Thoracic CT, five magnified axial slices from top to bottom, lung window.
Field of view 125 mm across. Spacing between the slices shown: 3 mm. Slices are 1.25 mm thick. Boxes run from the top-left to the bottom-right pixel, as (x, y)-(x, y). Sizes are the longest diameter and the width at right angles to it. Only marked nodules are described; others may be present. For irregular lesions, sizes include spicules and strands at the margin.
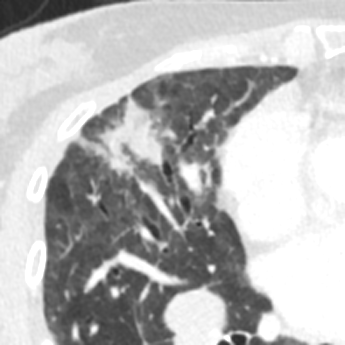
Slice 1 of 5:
Solid nodule in the lung, about 2.8 x 2.3 cm. Position: (105, 97)-(164, 172).
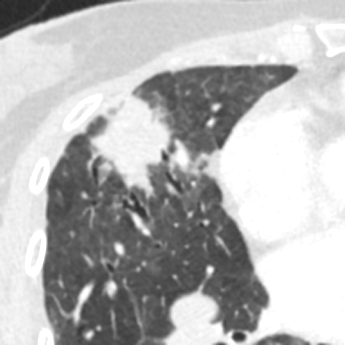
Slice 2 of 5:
A solid mass is seen in the lung, against the costal pleura; it measures about 3.8 x 2.9 cm on this slice. Position: (91, 92)-(171, 193).
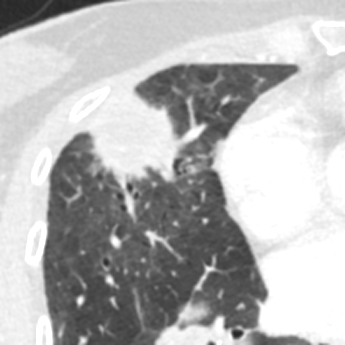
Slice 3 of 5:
Solid mass in the lung, abutting the pleura, about 3.6 x 3.0 cm. It is dense throughout, with no ground-glass part. Position: (90, 93)-(181, 179).
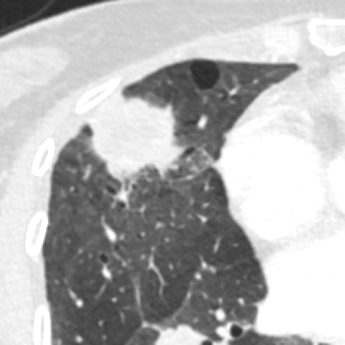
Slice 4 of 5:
There is a solid mass in the lung, against the costal pleura, measuring about 3.6 x 3.1 cm. It lies within (88, 89)-(181, 180).
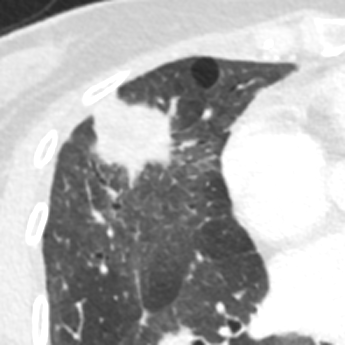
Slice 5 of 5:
A solid mass is seen in the lung, abutting the pleura; it measures about 3.4 x 2.7 cm on this slice. Its bounding box is (92, 92)-(172, 179).
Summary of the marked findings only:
Solid mass in the lung, up to 3.8 cm on these images.